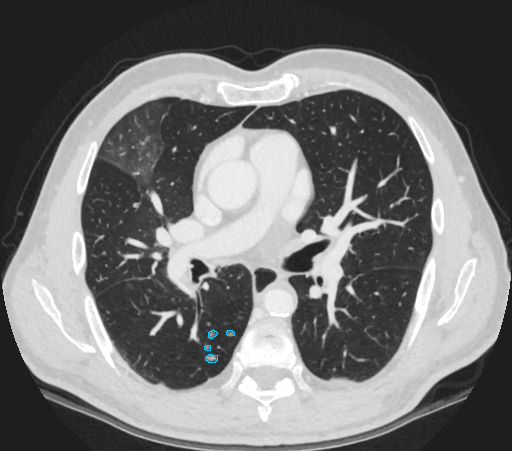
CT of the chest with intravenous contrast, axial image through the mid lungs, lung window (level -450, width 1500 HU).
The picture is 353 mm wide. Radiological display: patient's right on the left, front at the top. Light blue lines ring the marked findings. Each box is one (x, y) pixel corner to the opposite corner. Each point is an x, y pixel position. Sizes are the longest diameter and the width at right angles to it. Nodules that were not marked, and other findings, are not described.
On this image: This slice shows four pulmonary nodules. (1) 3 mm pulmonary nodule in the right mid zone, posteriorly, surrounded by aerated lung, at (207, 347). (2) Pulmonary nodule, 7 by 5 mm, in the right mid zone, posterior, within (206, 355) to (216, 361). (3) Pulmonary nodule, 6 by 4 mm, in the mid zone of the right lung, posteriorly, within (209, 331) to (216, 337). (4) Pulmonary nodule, 5 by 3 mm, in the right mid lung, posterior, within (227, 331) to (233, 334).
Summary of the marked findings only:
Multiple pulmonary nodules in the right lung, up to 7 mm here.